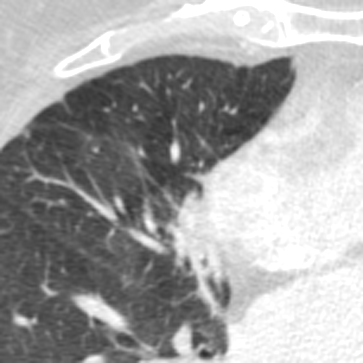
Chest CT, magnified axial slice, lung window (level -500, width 1500 HU).
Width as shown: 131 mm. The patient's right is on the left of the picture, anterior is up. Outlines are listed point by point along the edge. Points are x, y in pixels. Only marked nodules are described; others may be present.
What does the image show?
Solid mass in the lung, about 3.2 x 1.6 cm. It is larger on the slices below.
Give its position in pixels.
Outline: 196,189 190,195 185,212 173,229 176,250 195,267 221,274 222,269 217,261 210,233 208,203.